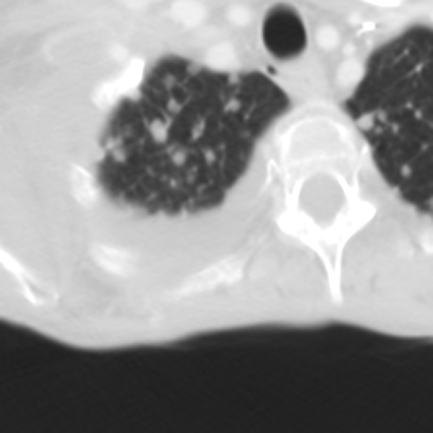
CT of the chest, series of three enlarged axial images, cranial to caudal, lung window.
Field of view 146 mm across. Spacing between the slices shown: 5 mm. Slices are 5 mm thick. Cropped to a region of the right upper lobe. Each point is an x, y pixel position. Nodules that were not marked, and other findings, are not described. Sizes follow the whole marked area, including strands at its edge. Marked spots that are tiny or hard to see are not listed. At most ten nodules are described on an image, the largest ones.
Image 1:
Numerous pulmonary nodules are seen on this slice. (1) 1.7 x 1.0 cm irregular nodule or cluster of touching nodules in the right lung, at (115, 147). (2) Pulmonary nodule, 0.6 x 0.5 cm, in the right lung, at (137, 97). (3) Pulmonary nodule, 1.0 x 0.8 cm, in the right lung, in contact with the chest wall pleura, at (157, 128). (4) 0.6 x 0.4 cm pulmonary nodule in the right lung, abutting the pleura, at (174, 105). (5) Lesion, 1.0 x 0.7 cm, in the right upper lobe, at (177, 153). (6) 0.8 x 0.5 cm lesion in the right upper lobe, at (192, 173). (7) 0.5 x 0.5 cm pulmonary nodule in the right lung, at (195, 70). (8) 0.9 x 0.7 cm cluster of touching nodules or irregular nodule in the right upper lobe, at (212, 157). (9) Pulmonary nodule, 0.8 x 0.5 cm, in the right lung, against the mediastinum or hilum, at (234, 79). (10) 1.2 x 1.0 cm cluster of touching nodules or irregular nodule, against the mediastinum or hilum, at (369, 120).
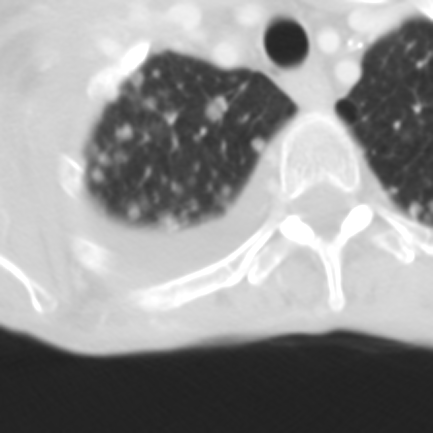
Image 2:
Numerous pulmonary nodules are seen on this slice. (1) 1.5 x 1.4 cm cluster of touching nodules or irregular nodule in the right lung, in contact with the chest wall pleura, at (104, 158). (2) Pulmonary nodule, 0.8 x 0.7 cm, in the right lung, abutting the pleura, at (125, 135). (3) Pulmonary nodule, 0.7 x 0.5 cm, in the right lung, at (138, 79). (4) 1.4 x 0.6 cm irregular nodule or cluster of touching nodules in the right lung, at (143, 206). (5) 0.7 x 0.6 cm pulmonary nodule in the right lung, at (172, 116). (6) 0.6 x 0.5 cm lesion in the right upper lobe, at (177, 189). (7) 1.5 x 0.8 cm cluster of touching nodules or irregular nodule in the right lung, abutting the pleura, at (193, 207). (8) Pulmonary nodule, 1.0 x 0.8 cm, in the right lung, at (218, 108). (9) 1.3 x 1.0 cm cluster of touching nodules or irregular nodule in the right upper lobe, at (222, 199). (10) 0.6 x 0.6 cm pulmonary nodule, at (416, 208).
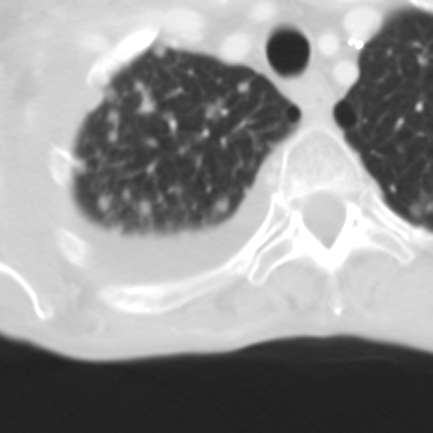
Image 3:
Numerous pulmonary nodules are seen on this slice. (1) 0.6 x 0.4 cm pulmonary nodule in the right lung, in contact with the chest wall pleura, at (80, 167). (2) Pulmonary nodule, 0.7 x 0.5 cm, in the right lung, at (105, 204). (3) Pulmonary nodule, 0.6 x 0.5 cm, in the right lung, at (112, 95). (4) Pulmonary nodule, 0.5 x 0.5 cm, in the right lung, at (113, 117). (5) 0.5 x 0.4 cm pulmonary nodule in the right lung, at (113, 136). (6) Irregular nodule or cluster of touching nodules, 1.4 x 0.7 cm, in the right lung, peripheral, at (149, 104). (7) 0.6 x 0.5 cm pulmonary nodule in the right lung, at (145, 208). (8) 0.5 x 0.5 cm pulmonary nodule in the right lung, in contact with the chest wall pleura, at (159, 51). (9) Pulmonary nodule, 0.9 x 0.4 cm, in the right lung, at (212, 109). (10) 0.6 x 0.5 cm lesion in the right upper lobe, at (222, 206).
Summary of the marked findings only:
These slices show multiple nodules in both lungs.